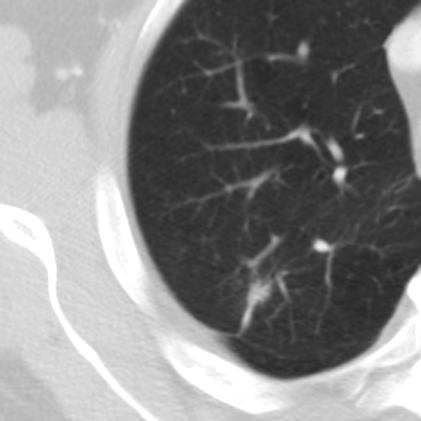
CT of the lungs, six enlarged axial slices from top to bottom, lung window (level -450, width 1500 HU).
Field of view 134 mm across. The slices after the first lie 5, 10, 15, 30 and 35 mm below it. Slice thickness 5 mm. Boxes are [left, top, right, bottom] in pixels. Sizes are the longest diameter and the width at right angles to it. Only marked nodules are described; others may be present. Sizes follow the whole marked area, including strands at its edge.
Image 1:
Solid mass in the lung, about 13 x 8 mm. Position: [247, 276, 273, 313].
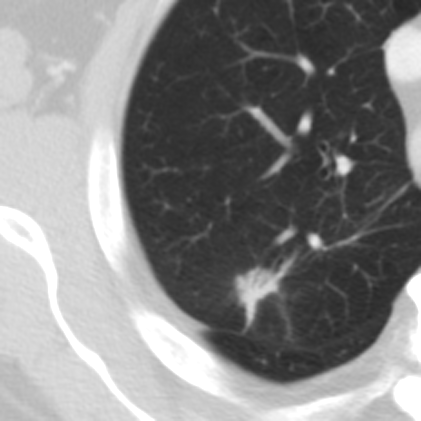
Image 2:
About 18 x 14 mm here. Its bounding box is [234, 270, 280, 324].
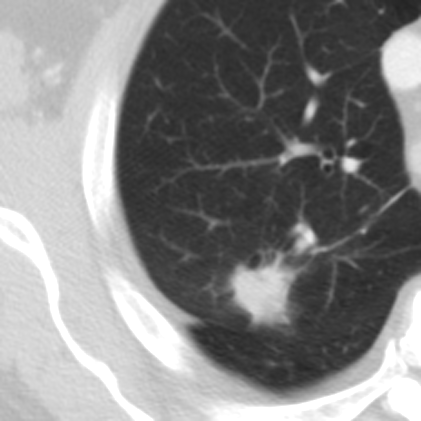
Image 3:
At this level it is about 19 x 18 mm. Location on the image: [232, 265, 288, 321].
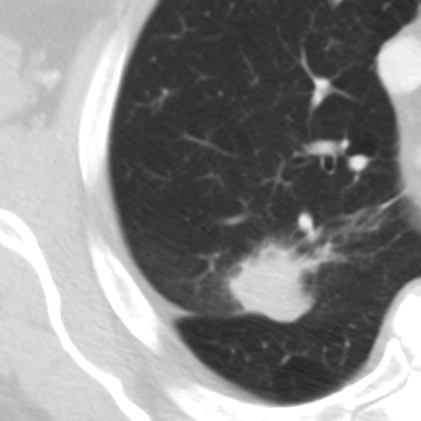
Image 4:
The mass measures about 29 x 24 mm here. Location on the image: [232, 249, 317, 322].
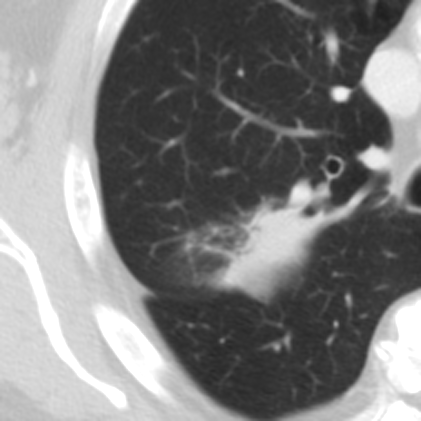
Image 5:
It measures about 40 x 19 mm on this slice. It is of uniform soft-tissue density and hides the vessels within it. It lies within [223, 207, 326, 289].
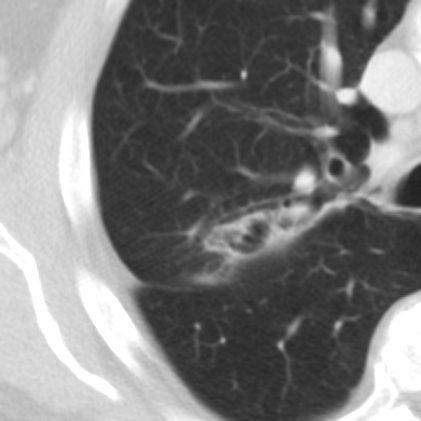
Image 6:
It measures about 22 x 11 mm on this slice. It lies within [258, 203, 320, 253].
Impression: Solid mass in the lung, up to 40 mm on these images.